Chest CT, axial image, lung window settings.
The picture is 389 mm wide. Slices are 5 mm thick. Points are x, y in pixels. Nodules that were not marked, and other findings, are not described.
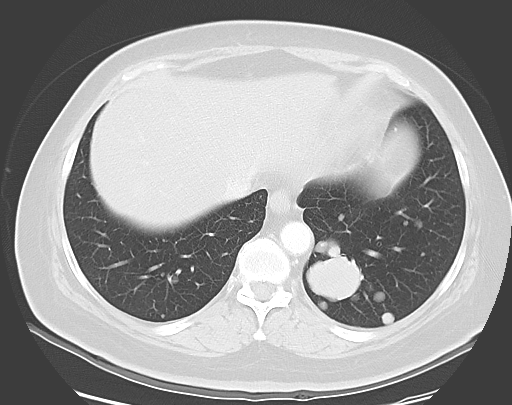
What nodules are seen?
There are eight pulmonary lesions on this slice. (1) 0.5 x 0.4 cm nodule in the right lower lung, posteriorly, subpleural, at (163, 315). (2) Solid lung mass, 5.4 x 4.3 cm, in the left lower lobe, posterior, at (337, 279). (3) Nodule, 0.7 x 0.6 cm, in the left lower lung, surrounded by aerated lung, at (342, 217). (4) Nodule, 1.0 x 0.9 cm, in the lower zone of the left lung, posteriorly, away from the chest wall, at (379, 297). (5) 1.0 x 1.0 cm nodule in the lower zone of the left lung, posterior, in contact with the chest wall pleura, at (386, 318). (6) 0.4 x 0.4 cm nodule in the lower zone of the left lung, away from the chest wall, at (406, 223). (7) Nodule, 0.6 x 0.6 cm, in the left lower zone, at (418, 224). (8) 0.3 x 0.2 cm nodule in the left lower zone, away from the chest wall, at (423, 254).